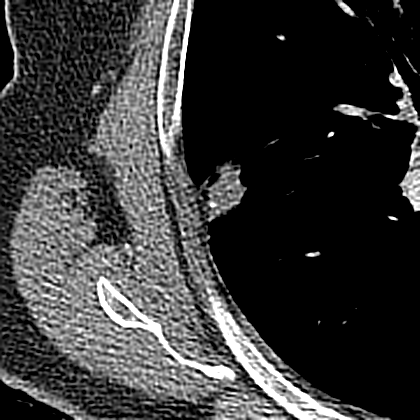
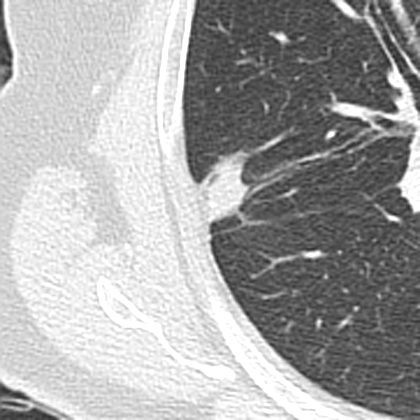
CT of the lungs, magnified axial image, shown in a soft-tissue window and a lung window.
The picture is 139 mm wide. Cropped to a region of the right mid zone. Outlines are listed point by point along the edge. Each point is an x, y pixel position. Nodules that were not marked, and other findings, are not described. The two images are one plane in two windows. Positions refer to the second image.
On this image: There is a solid lung nodule in the right mid lung, against the costal pleura, measuring about 2.6 x 1.6 cm. Its edge follows (242, 151) (223, 156) (197, 189) (204, 218) (210, 224) (233, 219) (240, 212) (250, 192) (249, 186) (243, 180) (250, 157).
Summary: Solid lung nodule in the right mid lung, 2.6 cm.